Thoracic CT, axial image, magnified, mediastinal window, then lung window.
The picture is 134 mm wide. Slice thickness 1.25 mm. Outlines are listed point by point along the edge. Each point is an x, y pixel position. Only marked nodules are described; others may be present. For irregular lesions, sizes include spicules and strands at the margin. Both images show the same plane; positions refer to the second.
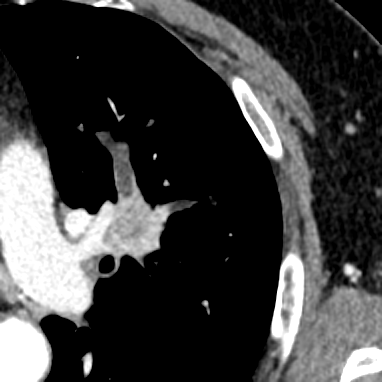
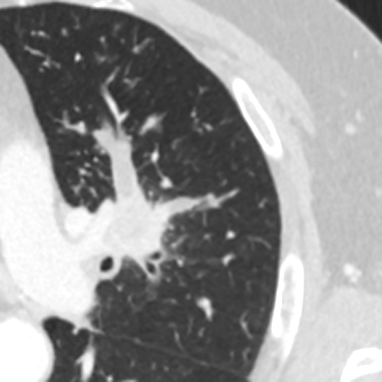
This slice shows an irregular solid mass of about 50 x 35 mm in the lung. It is dense throughout, with no ground-glass part. On the soft-tissue window it remains visible, about 100 HU. Its outline runs through 97,131 97,140 111,155 119,214 107,242 143,266 148,256 159,253 166,224 197,201 176,199 152,208 140,188 128,144 109,131.